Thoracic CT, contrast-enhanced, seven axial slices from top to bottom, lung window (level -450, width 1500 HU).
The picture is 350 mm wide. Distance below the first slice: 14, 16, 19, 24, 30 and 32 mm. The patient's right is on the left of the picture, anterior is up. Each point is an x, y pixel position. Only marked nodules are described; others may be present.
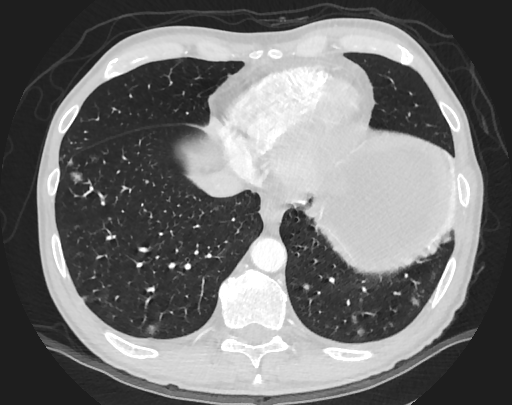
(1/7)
This slice shows seven pulmonary nodules. (1) 6 by 4 mm pulmonary nodule in the right lower lung, peripheral, at (71, 161). (2) Pulmonary nodule, 9 mm, in the right lower lung, close to the pleura, at (76, 177). (3) 7 mm pulmonary nodule in the right lower lung, posteriorly, at (152, 328). (4) Pulmonary nodule, 4 mm, in the left lower lung, posterior, away from the chest wall, at (306, 287). (5) 6 by 4 mm pulmonary nodule in the left lower zone, posterior, at (354, 318). (6) Pulmonary nodule, 6 mm, in the left lower zone, posteriorly, at (361, 332). (7) 6 mm pulmonary nodule in the left lower lung, posteriorly, at (415, 302).
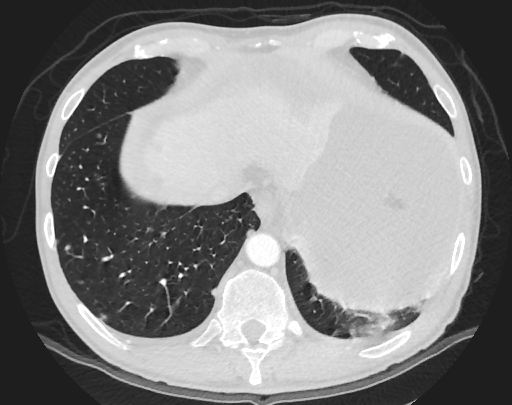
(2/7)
Six nodules are seen on this slice. (1) 5 mm pulmonary nodule in the lower zone of the right lung, close to the pleura, at (68, 247). (2) 4 mm pulmonary nodule in the right lower lung, anterior, away from the chest wall, at (100, 136). (3) Pulmonary nodule, 5 mm, in the right lower zone, posteriorly, abutting the pleura, at (104, 316). (4) 8 by 4 mm pulmonary nodule in the lower zone of the right lung, posteriorly, at (214, 291). (5) 8 by 4 mm pulmonary nodule, at (251, 231). (6) Pulmonary nodule, 6 mm, in the lower zone of the left lung, posteriorly, at (352, 331).
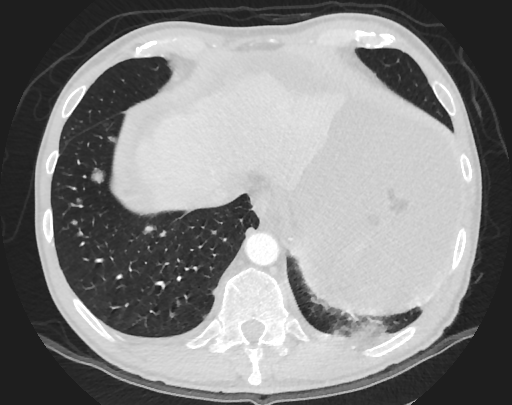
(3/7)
Four nodules are seen on this slice. (1) Pulmonary nodule, 12 by 10 mm, in the lower zone of the right lung, at (97, 175). (2) 8 by 5 mm pulmonary nodule in the right lower zone, at (147, 229). (3) 5 mm pulmonary nodule in the right lower zone, surrounded by aerated lung, at (163, 234). (4) 4 mm pulmonary nodule in the right lower lung, surrounded by aerated lung, at (214, 232).
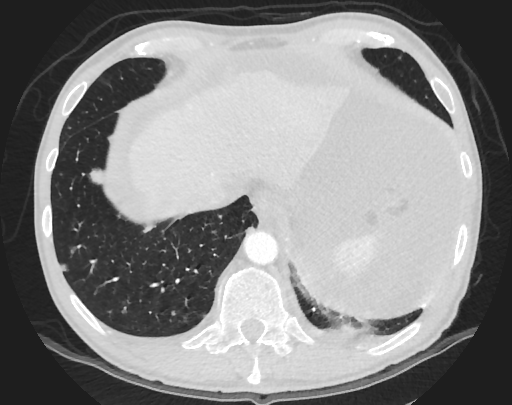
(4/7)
Three nodules are seen on this slice. (1) 6 mm pulmonary nodule in the right lower lung, posteriorly, in contact with the chest wall pleura, at (64, 267). (2) Pulmonary nodule, 11 by 11 mm, in the right lower zone, at (97, 175). (3) Pulmonary nodule, 4 mm, in the right lower zone, posteriorly, at (173, 312).
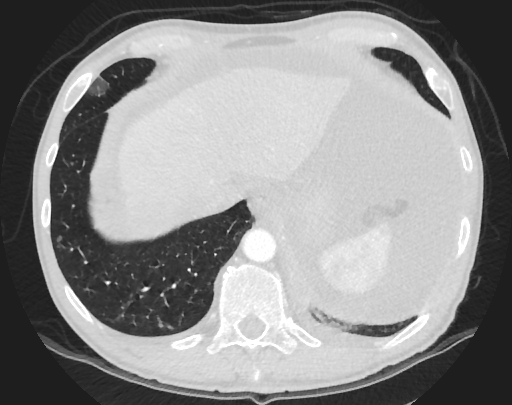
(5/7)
Two nodules are seen on this slice. (1) Pulmonary nodule, 4 mm, in the right lower lung, posteriorly, subpleural, at (161, 325). (2) Pulmonary nodule, 4 mm, in the right lower lung, posteriorly, peripheral, at (170, 327).
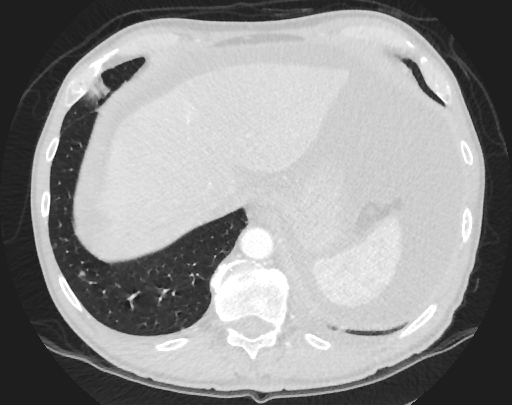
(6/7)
There are two pulmonary nodules on this slice. (1) 5 mm pulmonary nodule in the right lower zone, posteriorly, close to the pleura, at (81, 273). (2) Pulmonary nodule, 16 by 13 mm, in the right lower zone, anterior, at (98, 91).
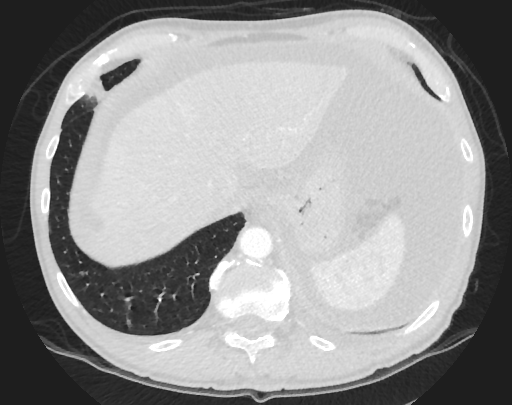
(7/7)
Two nodules are seen on this slice. (1) 18 by 16 mm pulmonary nodule in the right lower lung, anterior, at (94, 88). (2) Pulmonary nodule, 5 mm, in the lower zone of the right lung, posteriorly, at (129, 322).
IMPRESSION: Multiple pulmonary nodules in both lungs.